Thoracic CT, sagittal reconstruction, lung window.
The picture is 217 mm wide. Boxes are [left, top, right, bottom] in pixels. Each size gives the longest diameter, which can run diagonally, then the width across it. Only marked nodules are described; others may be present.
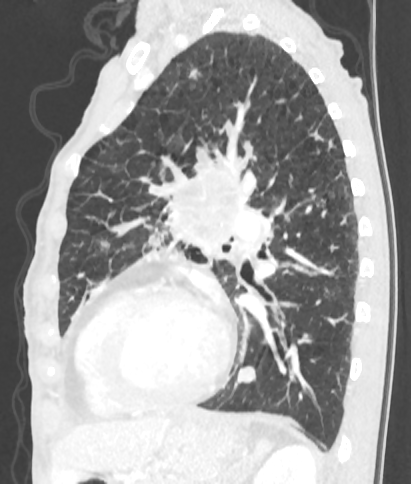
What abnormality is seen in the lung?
Solid nodule in the lower lobe, about 10 x 9 mm.
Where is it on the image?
It lies within [239, 366, 254, 381].